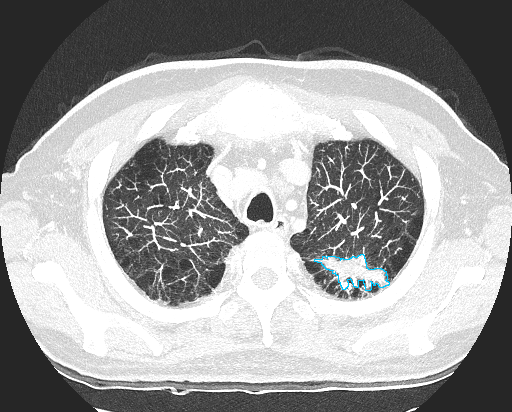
Chest CT, contrast-enhanced, axial maximum intensity projection, 9 mm slab, lung window settings.
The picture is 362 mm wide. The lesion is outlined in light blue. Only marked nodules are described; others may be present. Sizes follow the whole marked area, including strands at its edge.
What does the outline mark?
This projection shows a solid lung mass of about 5.4 x 2.7 cm in the upper zone of the left lung, posterior.